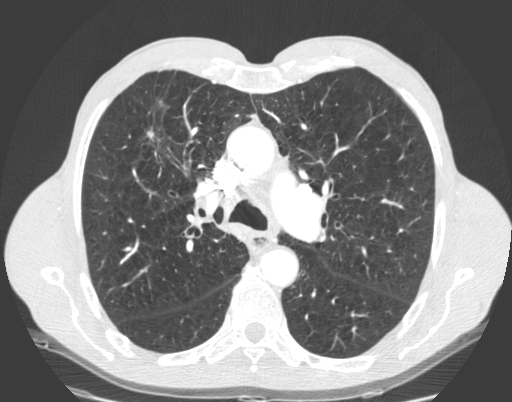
CT of the lungs with intravenous contrast, axial image, lung window (level -600, width 1600 HU).
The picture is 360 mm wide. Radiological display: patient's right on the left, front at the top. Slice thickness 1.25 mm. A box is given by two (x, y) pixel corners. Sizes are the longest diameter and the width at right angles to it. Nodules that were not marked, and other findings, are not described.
Description: Solid nodule in the upper zone of the right lung, anterior, about 6 mm. Position: (147, 132)-(154, 139).